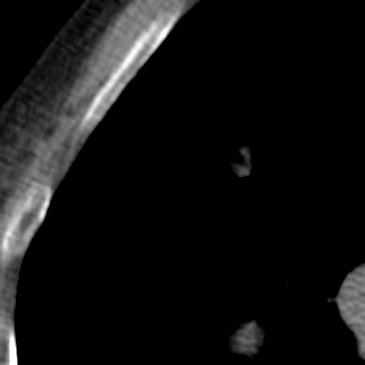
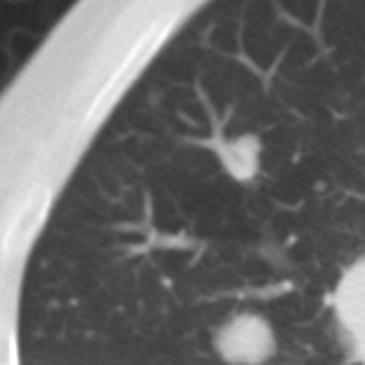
Chest CT, axial slice, magnified, mediastinal window, then lung window.
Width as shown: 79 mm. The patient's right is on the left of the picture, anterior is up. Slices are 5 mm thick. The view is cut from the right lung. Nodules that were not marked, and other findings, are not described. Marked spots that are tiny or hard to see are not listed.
On this image: This slice shows a nodule of about 13 x 11 mm in the right lung, surrounded by aerated lung.
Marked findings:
Right lung: nodule, 13 mm.